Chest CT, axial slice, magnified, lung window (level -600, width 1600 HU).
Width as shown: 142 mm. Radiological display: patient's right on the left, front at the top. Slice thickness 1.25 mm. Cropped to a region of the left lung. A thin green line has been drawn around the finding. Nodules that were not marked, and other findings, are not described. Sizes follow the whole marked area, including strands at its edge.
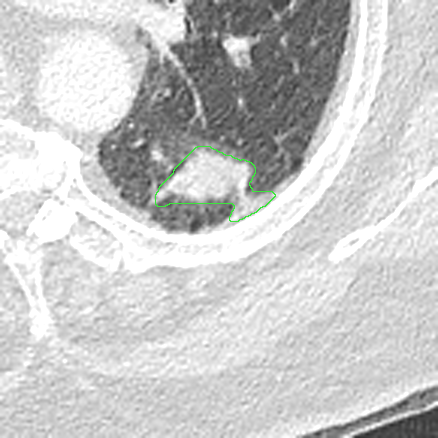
This slice shows an irregularly shaped solid lung mass of about 38 by 24 mm in the left lung.